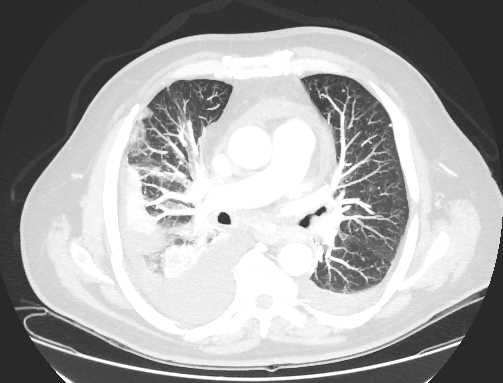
Chest CT, axial maximum intensity projection, 11 mm slab, lung window.
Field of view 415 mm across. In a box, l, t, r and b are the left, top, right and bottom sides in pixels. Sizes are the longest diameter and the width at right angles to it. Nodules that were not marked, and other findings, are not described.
There is a solid mass in the right lung, posterior, measuring about 40 x 29 mm. Position: l=160, t=244, r=203, b=278.